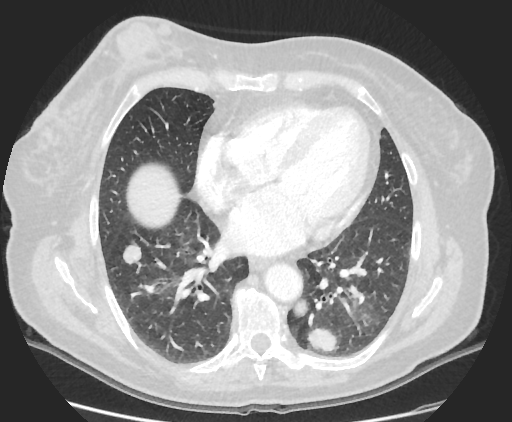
Chest CT with intravenous contrast, axial slice, lung window (level -500, width 1500 HU).
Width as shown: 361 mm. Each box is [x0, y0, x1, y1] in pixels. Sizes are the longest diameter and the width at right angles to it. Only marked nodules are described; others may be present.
On this image: There are three pulmonary nodules on this slice. (1) 14 by 12 mm lung nodule in the right lower lung, within [125, 245, 141, 262]. (2) Solid lung nodule, 12 by 10 mm, in the left lower lobe, posterior, within [295, 300, 307, 316]. (3) 20 by 16 mm solid lung nodule in the left lower lobe, posterior, within [309, 328, 335, 350].
Impression: Three pulmonary nodules in both lungs, the largest 20 mm on this slice.